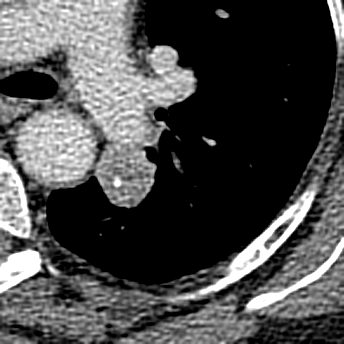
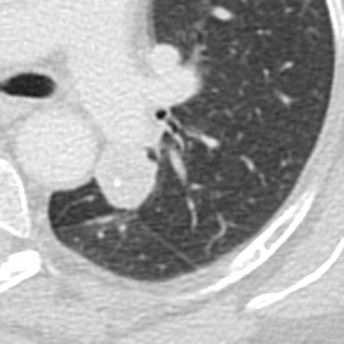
CT of the chest, axial slice, magnified, mediastinal window, then lung window.
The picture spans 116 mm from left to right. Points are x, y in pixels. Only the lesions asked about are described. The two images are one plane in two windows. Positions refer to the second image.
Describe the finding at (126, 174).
Solid nodule, about 25 by 22 mm. Calcification is seen within it.